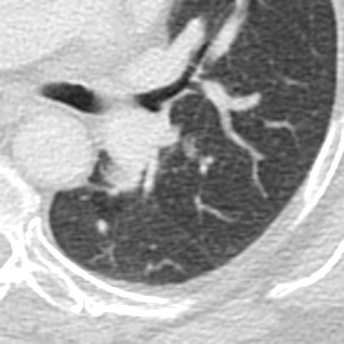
Thoracic CT, enlarged transverse slice, lung window (level -450, width 1500 HU).
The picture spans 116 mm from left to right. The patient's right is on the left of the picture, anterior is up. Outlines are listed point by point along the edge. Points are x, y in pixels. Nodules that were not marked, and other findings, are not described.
- Findings: Solid nodule in the lung, about 16 x 13 mm.
- Position: Its edge follows 99,166 99,175 112,197 133,192 140,185 145,170 144,163 134,163 130,160 107,160.